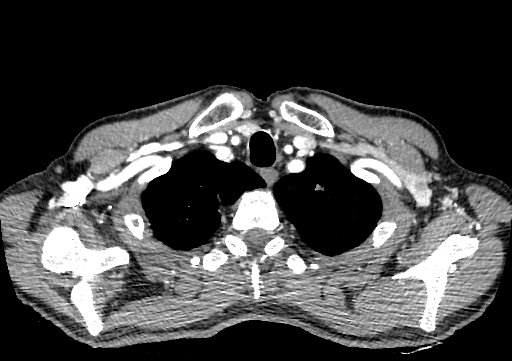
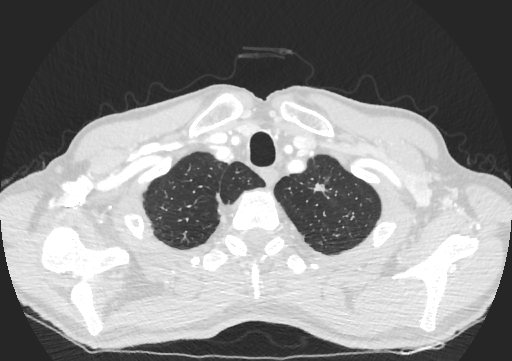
Chest CT, axial image, shown in a soft-tissue window and a lung window.
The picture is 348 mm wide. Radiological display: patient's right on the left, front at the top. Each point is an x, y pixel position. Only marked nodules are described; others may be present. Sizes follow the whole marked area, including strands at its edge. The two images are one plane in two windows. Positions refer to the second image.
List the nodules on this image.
This slice shows two pulmonary nodules. (1) 23 x 12 mm lesion in the right upper lobe, against the mediastinum or hilum, at (225, 210). (2) 7 mm solid nodule in the left upper lobe, at (318, 188).